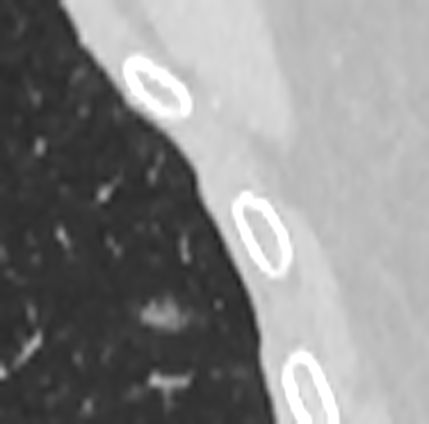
Chest CT, coronal reformatted image, magnified, lung window settings.
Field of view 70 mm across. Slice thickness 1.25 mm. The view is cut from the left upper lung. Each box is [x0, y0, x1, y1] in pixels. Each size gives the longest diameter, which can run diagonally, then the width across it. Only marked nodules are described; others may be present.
This plane shows a lung nodule of about 6 x 4 mm in the left upper zone. It lies within [149, 308, 181, 330].